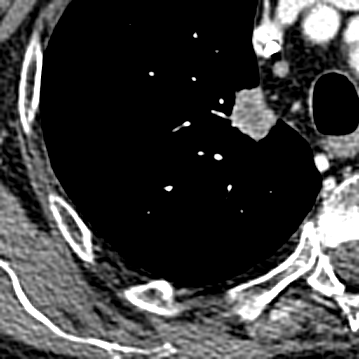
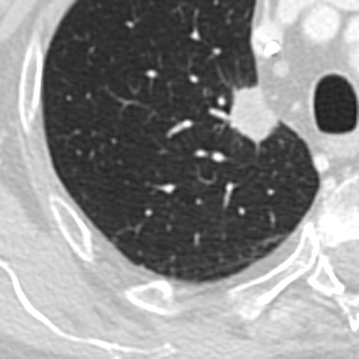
CT of the chest, transverse slice, magnified, shown in a soft-tissue window and a lung window.
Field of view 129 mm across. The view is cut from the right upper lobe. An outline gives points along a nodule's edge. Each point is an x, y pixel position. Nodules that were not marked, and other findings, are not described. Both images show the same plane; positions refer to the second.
There is a solid nodule in the right upper lobe, abutting the mediastinal or hilar structures, measuring about 2.2 x 1.6 cm. It is of uniform soft-tissue density and hides the vessels within it. On the soft-tissue window it remains visible, about 90 HU. Outline: 261,81 252,89 235,92 235,103 232,107 232,124 255,140 264,137 276,122 276,116 262,92.